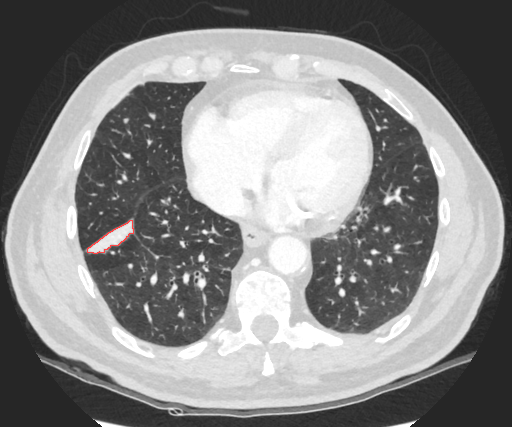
CT of the chest with intravenous contrast, axial image, lung window.
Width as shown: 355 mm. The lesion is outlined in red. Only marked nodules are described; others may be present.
There is an elongated, band-like lesion in the right lower lobe, measuring about 37 by 10 mm.